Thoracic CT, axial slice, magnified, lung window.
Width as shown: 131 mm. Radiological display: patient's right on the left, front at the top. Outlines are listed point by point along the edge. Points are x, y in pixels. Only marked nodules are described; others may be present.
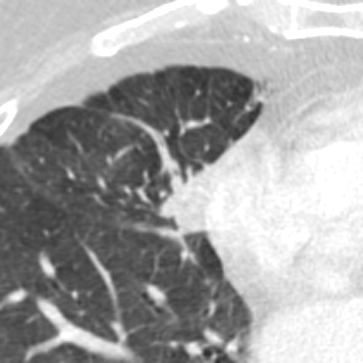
Findings: Solid mass in the lung, about 2.9 x 1.7 cm. It is larger on the slices below. Its outline runs through 214,164 209,164 190,178 178,176 171,195 161,208 161,213 173,221 181,236 197,234 203,230 205,204 217,172.